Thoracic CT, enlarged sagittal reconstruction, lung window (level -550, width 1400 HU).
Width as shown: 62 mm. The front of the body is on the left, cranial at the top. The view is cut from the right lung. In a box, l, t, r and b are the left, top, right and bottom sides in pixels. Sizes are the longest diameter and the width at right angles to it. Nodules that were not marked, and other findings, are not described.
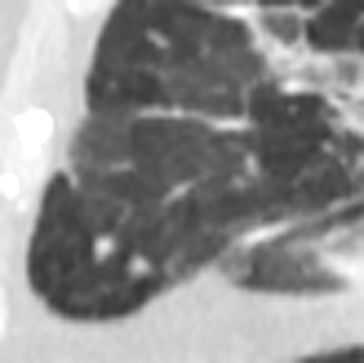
There are two pulmonary nodules on this plane. (1) 5 mm pulmonary nodule in the right lung, within l=95, t=234, r=117, b=262. (2) Pulmonary nodule, 4 by 2 mm, in the right lung, within l=137, t=258, r=145, b=278.